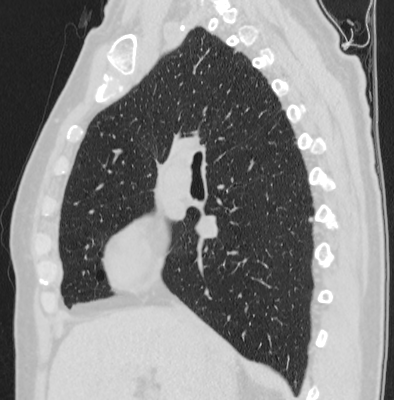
CT of the lungs, non-contrast, sagittal reformat, lung window.
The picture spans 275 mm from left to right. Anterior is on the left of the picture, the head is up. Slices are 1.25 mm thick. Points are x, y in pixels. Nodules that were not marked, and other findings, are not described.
{"findings": "A nodule is seen in the lung, posteriorly; it measures about 0.4 x 0.3 cm on this plane.", "position": "(310, 218).", "impression": "Nodule in the lung, 0.4 cm."}